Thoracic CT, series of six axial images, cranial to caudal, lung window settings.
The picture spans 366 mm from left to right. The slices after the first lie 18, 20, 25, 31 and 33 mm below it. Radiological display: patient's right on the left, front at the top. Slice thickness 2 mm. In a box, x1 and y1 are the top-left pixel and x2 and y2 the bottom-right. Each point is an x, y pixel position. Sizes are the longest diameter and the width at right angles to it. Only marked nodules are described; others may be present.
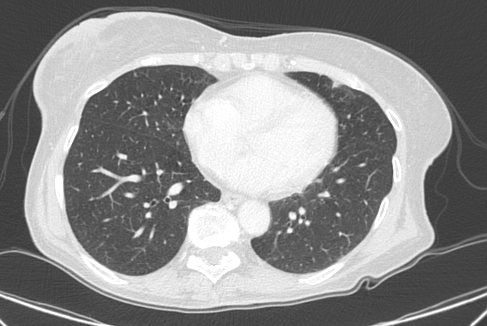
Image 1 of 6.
There is a nodule in the left lower zone, anterior, measuring about 8 by 6 mm. Position: x1=332 y1=80 x2=342 y2=88.
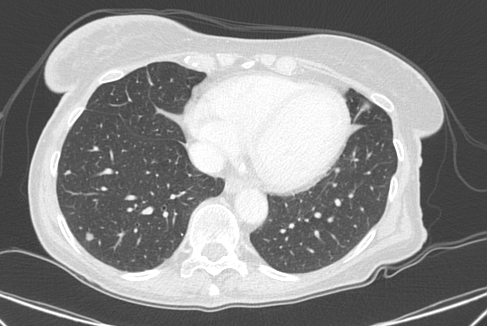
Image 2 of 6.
This slice shows three pulmonary nodules. (1) Nodule, 6 by 4 mm, in the lower zone of the right lung, peripheral, within x1=63 y1=170 x2=70 y2=175. (2) Nodule, 7 mm, in the right lower zone, posterior, subpleural, within x1=85 y1=232 x2=94 y2=241. (3) 7 by 4 mm nodule in the left lower lung, surrounded by aerated lung, within x1=326 y1=216 x2=334 y2=223.
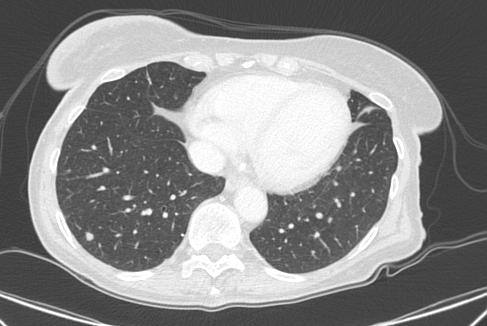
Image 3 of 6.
Three nodules are seen on this slice. (1) Nodule, 4 mm, in the lower zone of the right lung, at (69, 170). (2) 9 mm nodule in the lower zone of the right lung, posterior, peripheral, within x1=85 y1=232 x2=93 y2=240. (3) Nodule, 6 mm, in the lower zone of the left lung, away from the chest wall, at (329, 220).
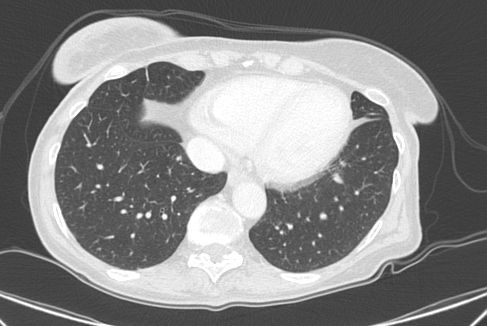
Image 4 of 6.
Two nodules are seen on this slice. (1) Solid nodule, 10 by 6 mm, in the left lower zone, within x1=333 y1=173 x2=343 y2=183. (2) Solid nodule, 6 by 4 mm, in the left lower lung, within x1=340 y1=162 x2=346 y2=167.
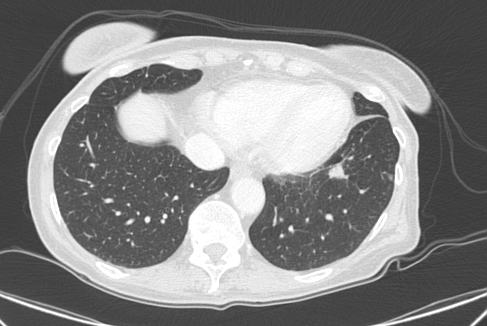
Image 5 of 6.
Two nodules are seen on this slice. (1) Solid nodule, 15 by 13 mm, in the left lower zone, within x1=329 y1=164 x2=348 y2=179. (2) 6 by 4 mm nodule in the lower zone of the left lung, abutting the pleura, at (391, 177).
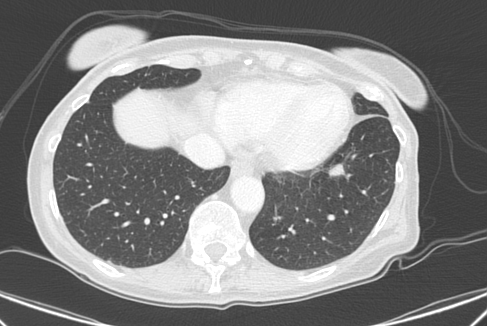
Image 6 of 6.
Solid nodule in the left lower lung, about 13 by 9 mm. It lies within x1=329 y1=164 x2=346 y2=176.
Summary: These slices show multiple nodules in both lungs.